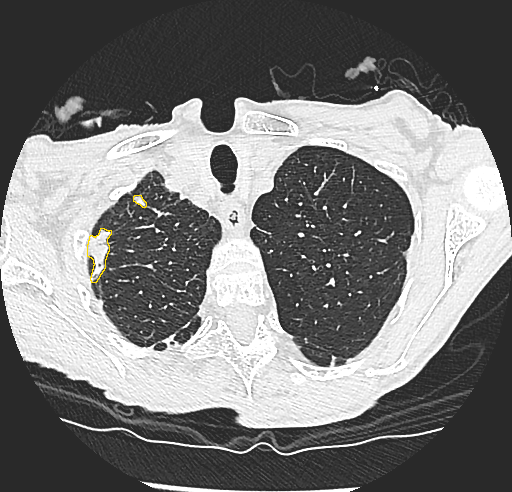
CT of the chest without contrast, axial image, lung window (level -550, width 1400 HU).
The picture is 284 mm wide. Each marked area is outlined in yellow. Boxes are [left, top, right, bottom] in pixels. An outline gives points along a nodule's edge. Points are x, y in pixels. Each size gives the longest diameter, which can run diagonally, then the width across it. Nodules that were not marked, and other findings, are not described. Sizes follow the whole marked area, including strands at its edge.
Findings: This slice shows at least two nodules. (1) 30 by 12 mm cluster of touching nodules or irregular nodule in the right lung, outline 103,229 95,238 90,237 88,255 94,259 95,263 92,281 96,280 103,269 108,250 106,238 110,231. (2) Solid nodule, 8 by 4 mm, in the right lung, anterior, within [134, 196, 145, 206].
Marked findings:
Multiple pulmonary nodules in the right lung, up to 30 mm here.